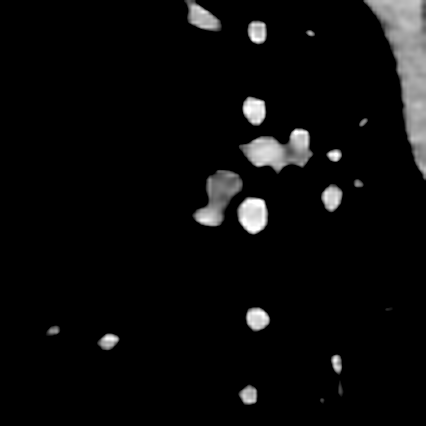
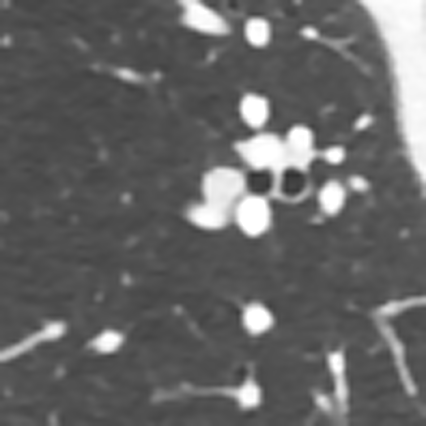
Chest CT, enlarged transverse slice, shown in a soft-tissue window and a lung window.
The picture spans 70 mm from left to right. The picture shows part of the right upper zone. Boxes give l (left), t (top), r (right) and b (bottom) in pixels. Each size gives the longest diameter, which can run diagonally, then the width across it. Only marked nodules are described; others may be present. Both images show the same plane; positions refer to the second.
- Findings: A solid lesion is seen in the right upper lung, surrounded by aerated lung; it measures about 8 mm on this slice.
- Appearance: It is dense throughout, with no ground-glass part.
- Position: It lies within l=202, t=168, r=249, b=210.
- Impression: Right upper lung: solid lesion, 8 mm in average diameter.